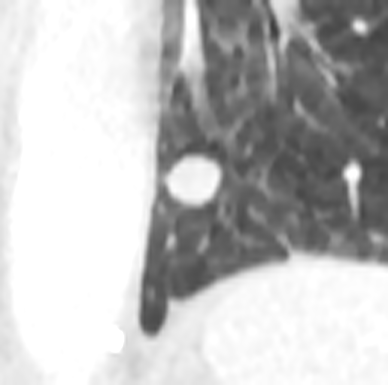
CT of the chest, targeted coronal reformat, lung window.
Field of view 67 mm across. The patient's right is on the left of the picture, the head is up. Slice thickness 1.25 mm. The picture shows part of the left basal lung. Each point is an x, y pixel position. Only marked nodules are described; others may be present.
On this image: There is a solid lung nodule in the basal zone of the left lung, measuring about 10 x 8 mm. It is of uniform soft-tissue density and hides the vessels within it. Location on the image: (197, 179).
IMPRESSION: 10 mm solid lung nodule in the left basal lung.